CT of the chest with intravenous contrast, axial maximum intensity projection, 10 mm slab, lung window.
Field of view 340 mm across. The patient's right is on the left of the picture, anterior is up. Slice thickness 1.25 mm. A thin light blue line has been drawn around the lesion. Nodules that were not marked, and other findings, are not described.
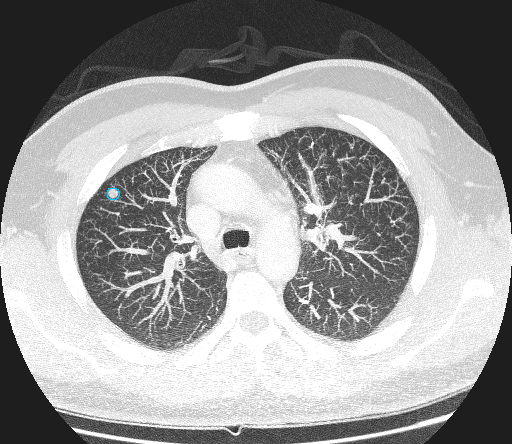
On this image: There is a round solid nodule in the right upper lobe, anteriorly, measuring about 7 mm.
Impression: Right upper lobe: solid nodule, mean diameter 7 mm.